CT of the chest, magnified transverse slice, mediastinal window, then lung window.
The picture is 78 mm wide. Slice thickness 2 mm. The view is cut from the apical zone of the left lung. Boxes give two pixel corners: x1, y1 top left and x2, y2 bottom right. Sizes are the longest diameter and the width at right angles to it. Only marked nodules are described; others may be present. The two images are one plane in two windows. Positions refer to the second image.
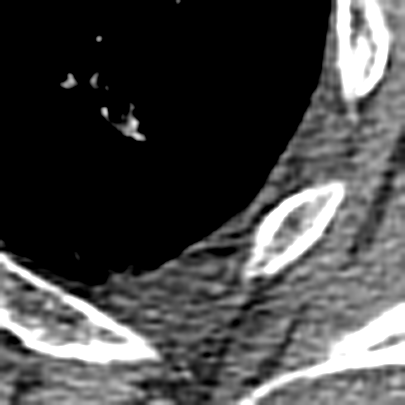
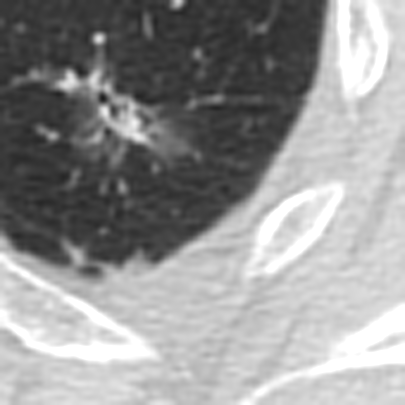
FINDINGS: Lung nodule in the apical zone of the left lung, about 15 x 9 mm. It lies within x1=110 y1=102 x2=185 y2=161.
Summary: Lung nodule in the left apical zone, 15 mm.